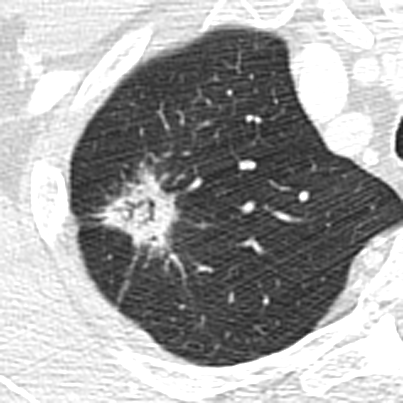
CT of the lungs, axial image, magnified, lung window.
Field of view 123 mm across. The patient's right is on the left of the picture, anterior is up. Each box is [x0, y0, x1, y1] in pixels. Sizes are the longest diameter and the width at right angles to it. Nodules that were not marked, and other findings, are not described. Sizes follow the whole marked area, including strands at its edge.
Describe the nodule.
This slice shows a solid mass of about 2.9 x 2.6 cm in the lung.
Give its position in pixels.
Its bounding box is [91, 167, 182, 252].